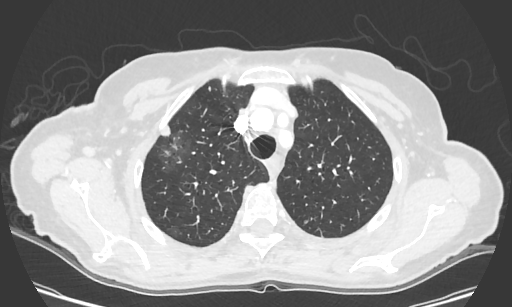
Thoracic CT with intravenous contrast, series of seven axial images, cranial to caudal, lung window settings.
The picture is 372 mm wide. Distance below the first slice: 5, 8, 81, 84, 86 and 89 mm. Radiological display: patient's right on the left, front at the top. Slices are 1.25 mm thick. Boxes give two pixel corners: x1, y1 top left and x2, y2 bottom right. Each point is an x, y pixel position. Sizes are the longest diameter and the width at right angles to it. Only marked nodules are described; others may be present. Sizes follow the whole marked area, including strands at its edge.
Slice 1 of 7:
There is a solid lesion in the right upper zone, abutting the pleura, measuring about 7 mm. It is of uniform soft-tissue density and hides the vessels within it. Its bounding box is x1=162 y1=126 x2=170 y2=135.
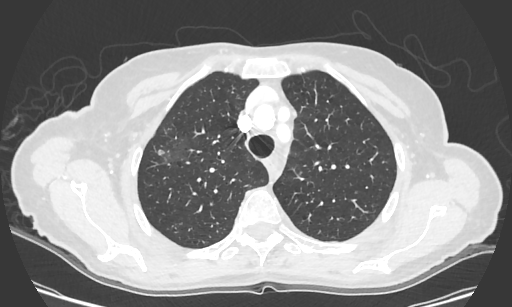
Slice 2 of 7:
This slice shows a nodule of about 4 mm in the right upper zone, peripheral. Distance to the pleura is about 10 mm. Position: (161, 152).
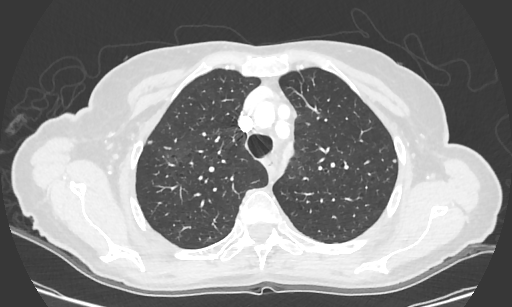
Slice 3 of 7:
This slice shows a nodule of about 4 mm in the right upper lung. Location on the image: (149, 143).
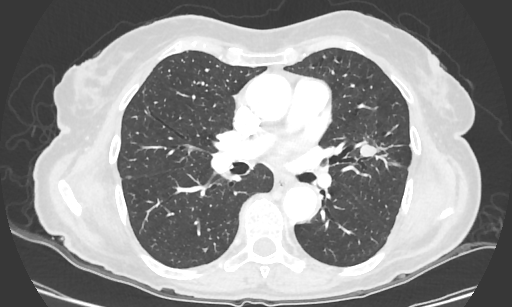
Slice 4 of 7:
This slice shows a solid nodule of about 11 x 7 mm in the mid zone of the left lung. Its bounding box is x1=361 y1=146 x2=375 y2=156.
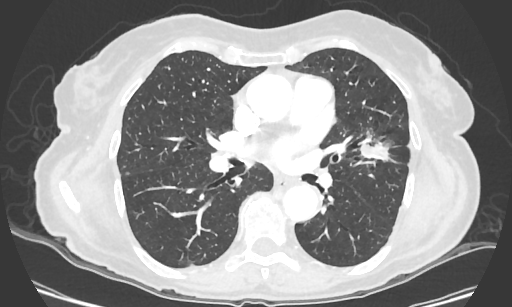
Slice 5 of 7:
This slice shows a solid nodule of about 20 x 14 mm in the left mid lung. Location on the image: x1=361 y1=144 x2=386 y2=160.
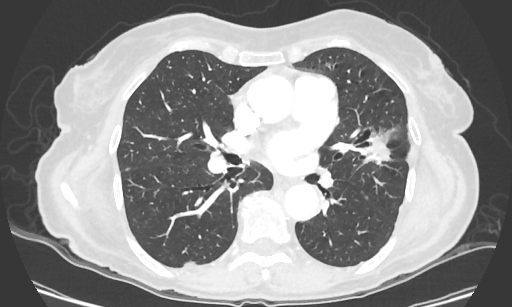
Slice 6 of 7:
A lobulated or irregular solid nodule is seen in the left mid lung; it measures about 24 x 20 mm on this slice. Location on the image: x1=366 y1=131 x2=391 y2=162.
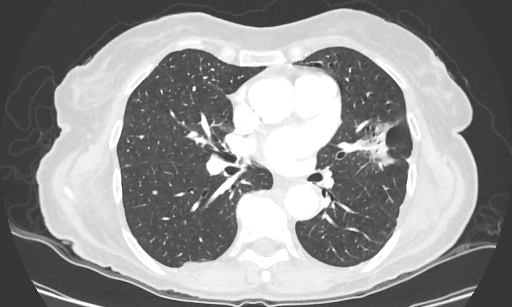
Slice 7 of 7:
Cluster of touching nodules or irregular nodule in the mid zone of the left lung, about 21 x 14 mm. Position: x1=370 y1=136 x2=391 y2=164.
Conclusion: These slices show multiple nodules in both lungs.